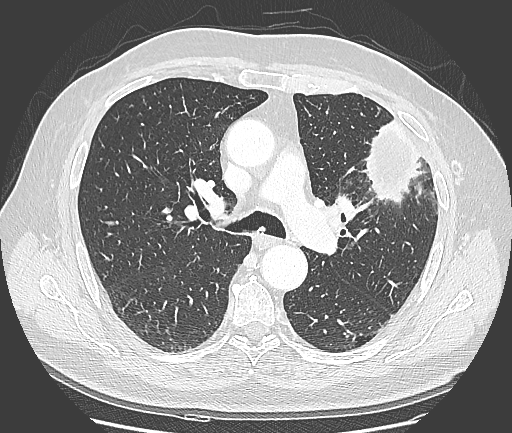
CT of the lungs, transverse slice at the level of the middle lung zones, lung window (level -600, width 1600 HU).
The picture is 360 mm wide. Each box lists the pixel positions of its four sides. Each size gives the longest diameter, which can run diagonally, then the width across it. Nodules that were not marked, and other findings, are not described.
Solid lung mass in the left mid lung, anterior, about 5.9 x 4.5 cm. Position: left=361, top=119, right=425, bottom=202.